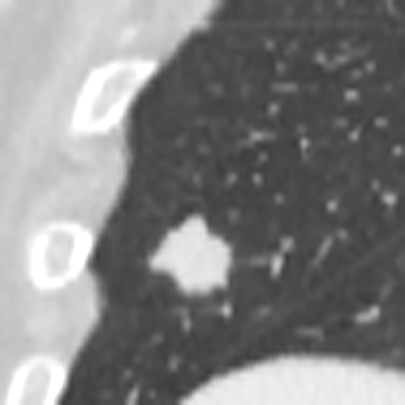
CT of the lungs, targeted sagittal reconstruction, lung window.
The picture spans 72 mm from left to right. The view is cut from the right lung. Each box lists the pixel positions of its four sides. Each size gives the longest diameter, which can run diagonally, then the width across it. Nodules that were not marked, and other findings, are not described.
- Findings: Solid lung nodule in the right lung, about 16 x 14 mm.
- Appearance: It is of uniform soft-tissue density and hides the vessels within it.
- Position: Its bounding box is left=148, top=216, right=233, bottom=292.